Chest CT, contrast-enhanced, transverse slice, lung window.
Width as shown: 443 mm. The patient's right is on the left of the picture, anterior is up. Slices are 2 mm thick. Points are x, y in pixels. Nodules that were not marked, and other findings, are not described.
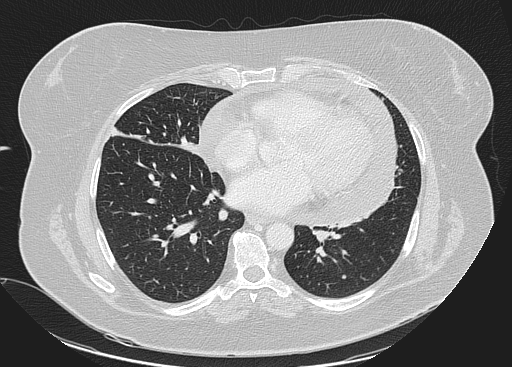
This slice shows a nodule of about 5 mm in the lower zone of the left lung, posteriorly. Position: (344, 277).